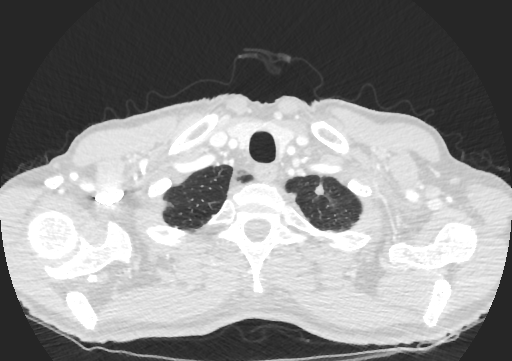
Thoracic CT with intravenous contrast, series of four axial images, cranial to caudal, lung window settings.
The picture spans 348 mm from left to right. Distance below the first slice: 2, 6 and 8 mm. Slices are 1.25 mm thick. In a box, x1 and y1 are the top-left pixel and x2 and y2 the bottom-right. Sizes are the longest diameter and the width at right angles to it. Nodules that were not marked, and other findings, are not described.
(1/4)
This slice shows a solid nodule of about 7 mm in the left upper lobe. It lies within x1=315 y1=185 x2=323 y2=194.
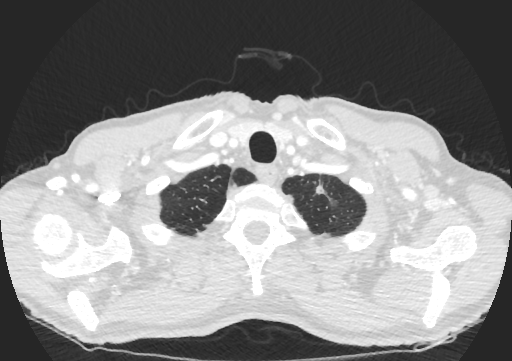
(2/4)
A solid nodule is seen in the left upper lobe; it measures about 6 mm on this slice. It is larger on the slices above. Location on the image: x1=316 y1=185 x2=323 y2=193.
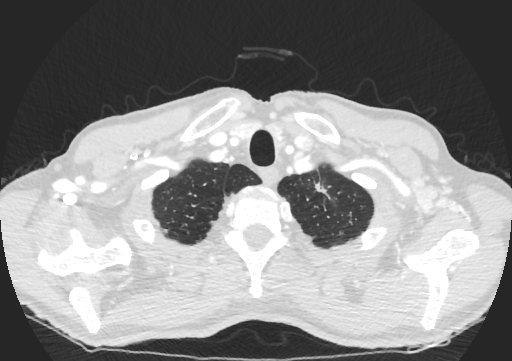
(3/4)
Solid nodule in the left upper lobe, about 10 by 5 mm. Location on the image: x1=317 y1=182 x2=327 y2=192.
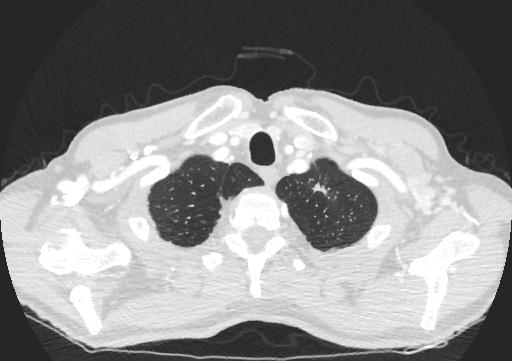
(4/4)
Two nodules are seen on this slice. (1) Lesion, 14 by 8 mm, in the right upper lobe, within x1=221 y1=196 x2=234 y2=213. (2) Solid nodule, 10 by 6 mm, in the left upper lobe, within x1=313 y1=184 x2=325 y2=194.
IMPRESSION: These slices show two nodules, one in each lung.